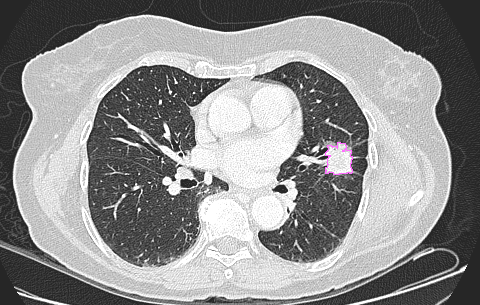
CT of the lungs with intravenous contrast, axial slice, lung window (level -500, width 1500 HU).
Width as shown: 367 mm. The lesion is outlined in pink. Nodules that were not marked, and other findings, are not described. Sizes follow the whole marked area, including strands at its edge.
Solid mass in the left mid zone, about 26 by 25 mm.